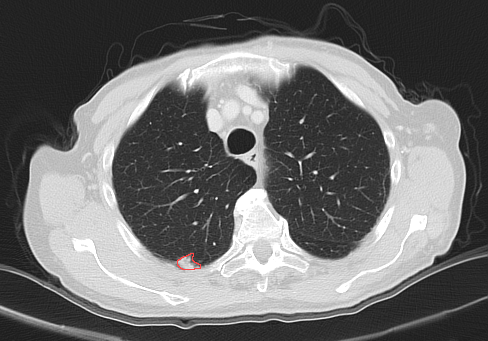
CT of the lungs, contrast-enhanced, transverse slice, lung window settings.
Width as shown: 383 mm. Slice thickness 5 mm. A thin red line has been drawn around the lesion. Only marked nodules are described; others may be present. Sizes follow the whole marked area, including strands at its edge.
An irregular nodule or cluster of touching nodules is seen in the upper zone of the right lung, posterior, abutting the pleura; it measures about 18 by 13 mm on this slice.